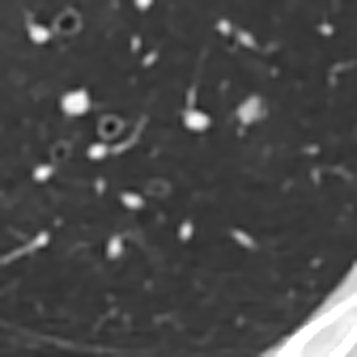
Chest CT, enlarged transverse slice, lung window settings.
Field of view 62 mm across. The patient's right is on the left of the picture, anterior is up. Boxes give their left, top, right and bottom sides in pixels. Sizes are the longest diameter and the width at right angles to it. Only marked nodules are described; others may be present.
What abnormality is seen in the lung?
Solid nodule in the lung, about 0.6 x 0.4 cm.
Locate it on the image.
It lies within left=240, top=98, right=267, bottom=126.